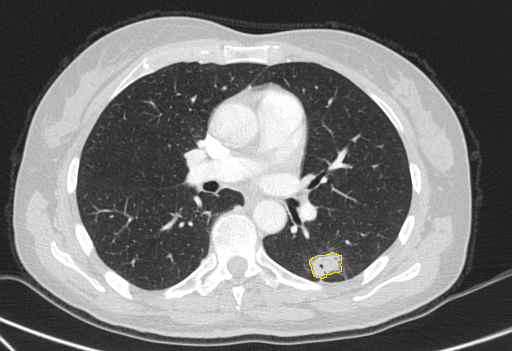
CT of the lungs, contrast-enhanced, axial slice through the mid lungs, lung window (level -450, width 1500 HU).
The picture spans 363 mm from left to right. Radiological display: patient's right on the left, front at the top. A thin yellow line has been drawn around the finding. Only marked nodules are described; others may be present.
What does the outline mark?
Solid nodule in the left mid lung, posteriorly, about 23 by 18 mm.